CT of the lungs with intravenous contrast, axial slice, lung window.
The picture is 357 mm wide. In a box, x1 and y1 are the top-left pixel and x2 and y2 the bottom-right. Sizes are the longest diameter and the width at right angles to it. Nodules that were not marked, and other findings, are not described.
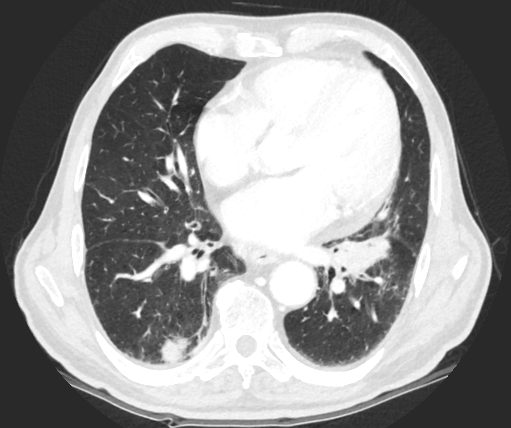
On this image: Two lesions are seen on this slice. (1) Solid mass, 21 x 17 mm, in the mid zone of the right lung, posterior, within x1=162 y1=339 x2=187 y2=361. (2) 39 x 24 mm solid mass in the mid zone of the left lung, within x1=335 y1=237 x2=388 y2=275.
Conclusion: Two pulmonary lesions, one in each lung, the largest 39 mm on this slice.